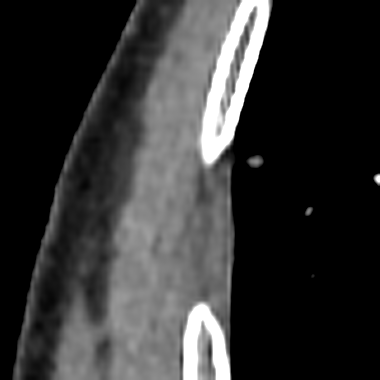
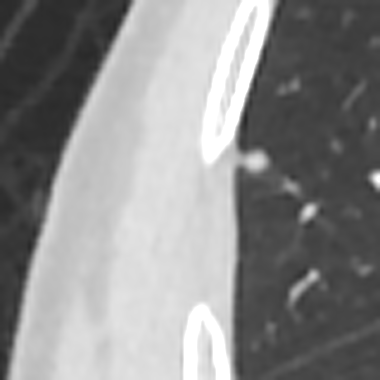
CT of the lungs, targeted axial image, shown in a soft-tissue window and a lung window.
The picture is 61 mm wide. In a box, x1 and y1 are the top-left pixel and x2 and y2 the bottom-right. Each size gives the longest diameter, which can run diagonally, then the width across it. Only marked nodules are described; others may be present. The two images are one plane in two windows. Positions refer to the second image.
Findings: There is a nodule in the lung, in contact with the chest wall pleura, measuring about 5 mm. It lies within x1=243 y1=152 x2=270 y2=175.
Conclusion: Nodule in the lung, 5 mm.